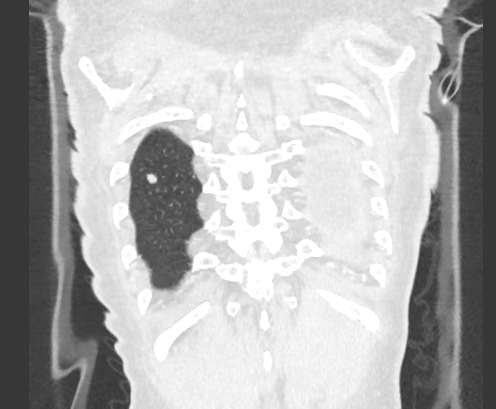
CT of the chest, coronal reconstruction, lung window (level -600, width 1500 HU).
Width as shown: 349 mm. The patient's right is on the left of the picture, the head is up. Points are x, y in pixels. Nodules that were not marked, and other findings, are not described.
On this image: Solid nodule in the right lung, about 7 mm. Position: (151, 177).
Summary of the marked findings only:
Solid nodule in the right lung, 7 mm.